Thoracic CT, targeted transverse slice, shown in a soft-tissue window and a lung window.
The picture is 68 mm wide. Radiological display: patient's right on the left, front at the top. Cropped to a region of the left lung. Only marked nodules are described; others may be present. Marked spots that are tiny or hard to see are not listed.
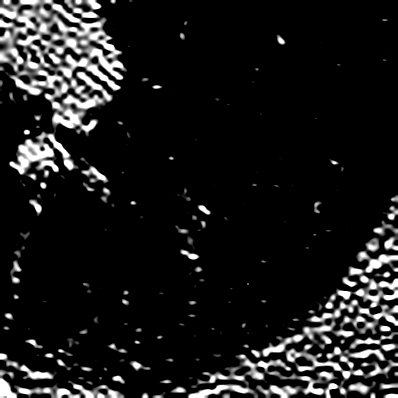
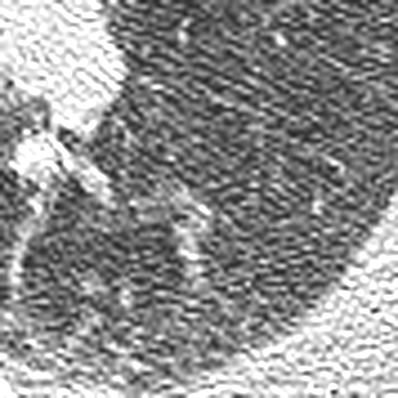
FINDINGS: There is a subsolid lung nodule in the left lung, measuring about 14 by 9 mm.
Impression: Subsolid lung nodule in the left lung, 14 mm.